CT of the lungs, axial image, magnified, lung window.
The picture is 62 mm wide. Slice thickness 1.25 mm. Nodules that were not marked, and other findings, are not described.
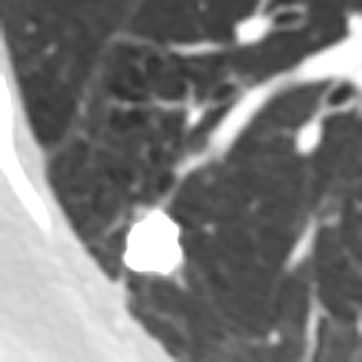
Description: There is a nodule in the lung, close to the pleura, measuring about 14 by 12 mm.
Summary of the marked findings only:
14 mm nodule in the lung.